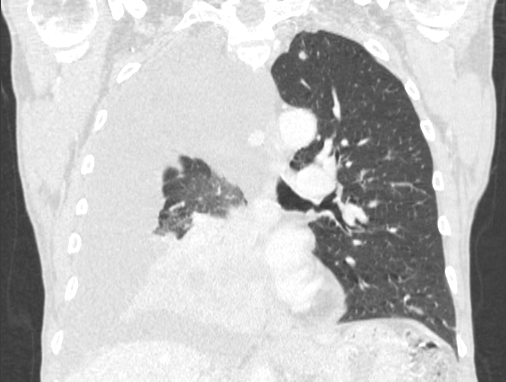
CT of the chest, coronal reformatted image, lung window.
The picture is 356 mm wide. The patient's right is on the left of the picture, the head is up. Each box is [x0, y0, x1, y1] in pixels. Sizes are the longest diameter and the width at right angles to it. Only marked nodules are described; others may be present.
Nodule in the left lung, about 6 mm. Location on the image: [299, 52, 306, 59].